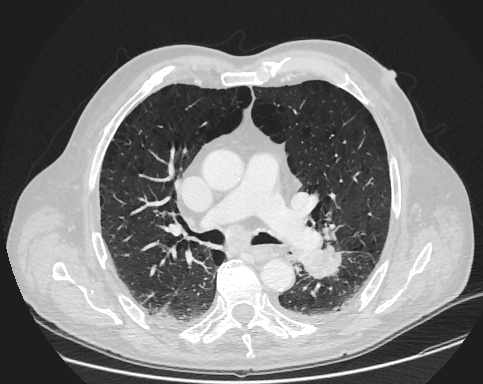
CT of the chest with intravenous contrast, axial image, lung window (level -450, width 1500 HU).
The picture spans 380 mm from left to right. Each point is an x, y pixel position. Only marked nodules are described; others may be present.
On this image: This slice shows a solid mass of about 3.9 x 2.8 cm in the left mid zone, posteriorly, against the mediastinum or hilum. It is dense throughout, with no ground-glass part. Location on the image: (321, 264).
Conclusion: Left mid lung: solid mass, 3.9 cm.